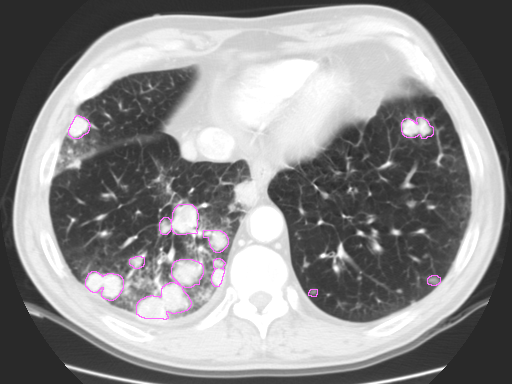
Chest CT, axial slice, lung window settings.
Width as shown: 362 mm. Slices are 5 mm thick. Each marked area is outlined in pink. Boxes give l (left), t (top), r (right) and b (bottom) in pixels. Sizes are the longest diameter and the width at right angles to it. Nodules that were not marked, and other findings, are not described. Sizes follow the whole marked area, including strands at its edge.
This slice shows at least ten lesions. (1) 1.6 x 1.3 cm nodule in the right basal zone, within l=69, t=116, r=89, b=137. (2) 2.6 x 1.8 cm nodule in the right basal lung, posterior, within l=86, t=272, r=122, b=299. (3) 1.0 x 0.7 cm nodule in the right basal zone, posterior, surrounded by aerated lung, within l=130, t=257, r=143, b=267. (4) Irregular mass or group of merging nodules, 5.7 x 3.2 cm, in the right lower lung, posteriorly, within l=137, t=260, r=202, b=318. (5) 2.9 x 2.3 cm nodule in the basal zone of the right lung, surrounded by aerated lung, within l=160, t=205, r=197, b=233. (6) 1.9 x 1.4 cm nodule in the right basal zone, posterior, within l=204, t=231, r=227, b=251. (7) 1.9 x 0.8 cm cluster of touching nodules or irregular nodule in the right basal lung, posterior, within l=212, t=259, r=224, b=285. (8) 0.6 x 0.4 cm nodule in the left lower lung, posterior, within l=309, t=290, r=316, b=295. (9) 2.3 x 1.6 cm nodule in the left basal zone, anterior, within l=402, t=118, r=432, b=137. (10) Nodule, 0.9 x 0.6 cm, in the left basal lung, posterior, within l=428, t=276, r=439, b=284.